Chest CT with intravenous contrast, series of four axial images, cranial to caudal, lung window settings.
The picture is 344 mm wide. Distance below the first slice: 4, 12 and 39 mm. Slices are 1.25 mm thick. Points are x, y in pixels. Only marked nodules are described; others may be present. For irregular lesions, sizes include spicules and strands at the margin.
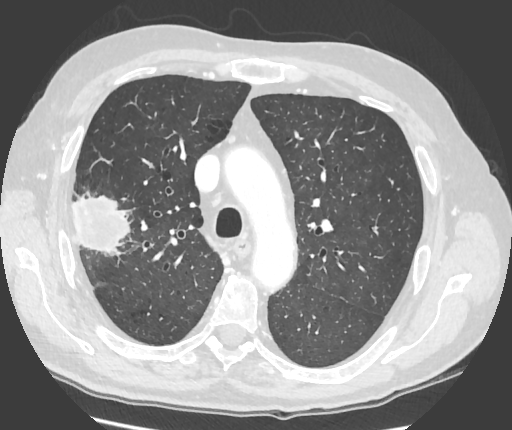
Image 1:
There is a solid mass in the right upper lobe, abutting the pleura, measuring about 4.9 x 3.9 cm. It is dense throughout, with no ground-glass part. Location on the image: (99, 225).
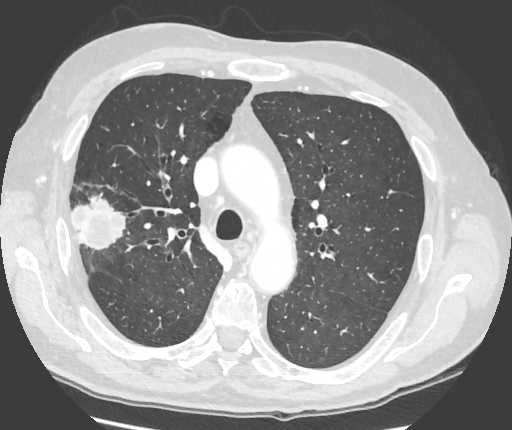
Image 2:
At this level it is about 4.0 x 3.6 cm. It lies at (98, 226).
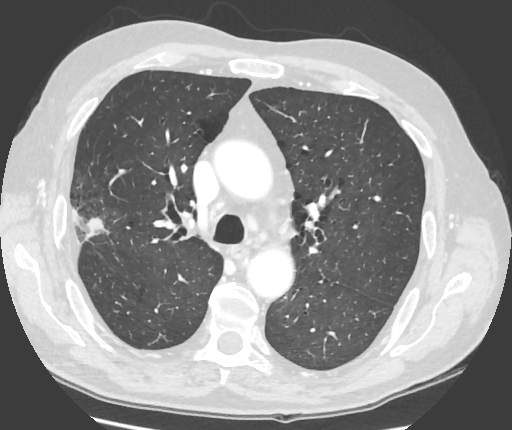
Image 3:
About 3.1 x 1.9 cm here. It is larger on the slices above. Location on the image: (91, 227).
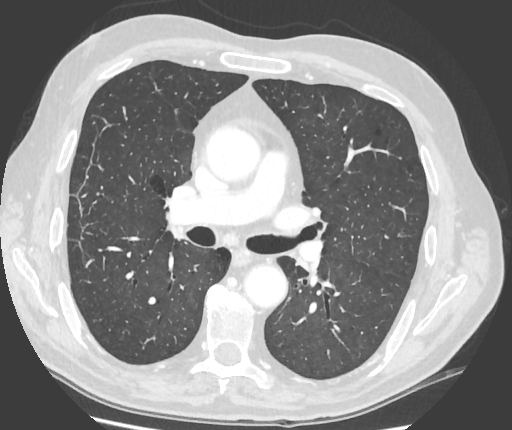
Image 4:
No marked nodule on this slice.
Conclusion: Solid mass in the right upper lobe, up to 4.9 cm on these images.